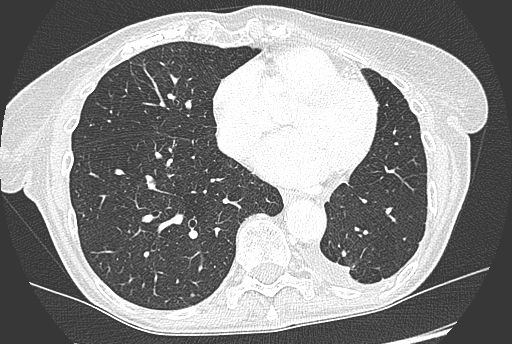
CT of the chest, transverse slice, lung window.
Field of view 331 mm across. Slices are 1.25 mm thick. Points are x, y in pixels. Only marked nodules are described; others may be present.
FINDINGS: A nodule is seen in the right lower lung, posteriorly, close to the pleura; it measures about 0.4 x 0.3 cm on this slice. Position: (193, 296).
Impression: Nodule in the lower zone of the right lung, 0.4 cm.